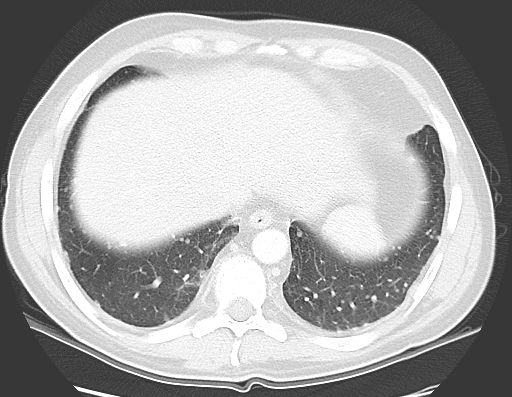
CT of the chest with intravenous contrast, axial slice, lung window (level -600, width 1500 HU).
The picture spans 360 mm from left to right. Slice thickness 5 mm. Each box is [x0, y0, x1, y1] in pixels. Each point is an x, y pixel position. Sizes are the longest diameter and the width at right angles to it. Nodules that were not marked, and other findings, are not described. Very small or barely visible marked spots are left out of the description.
FINDINGS: At least six nodules are seen on this slice. (1) Nodule, 0.6 x 0.3 cm, in the right basal lung, at (71, 205). (2) Cluster of touching nodules or irregular nodule, 0.7 x 0.4 cm, in the right basal lung, within [179, 237, 189, 243]. (3) 0.5 x 0.4 cm nodule in the left basal zone, at (300, 233). (4) Nodule, 0.5 x 0.3 cm, in the left basal lung, posteriorly, away from the chest wall, at (367, 297). (5) 0.6 x 0.4 cm nodule in the left basal zone, within [383, 256, 390, 261]. (6) Nodule, 0.7 x 0.6 cm, in the basal zone of the left lung, in contact with the chest wall pleura, within [429, 230, 438, 238].
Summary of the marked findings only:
Multiple pulmonary nodules in both lungs, up to 0.7 cm here.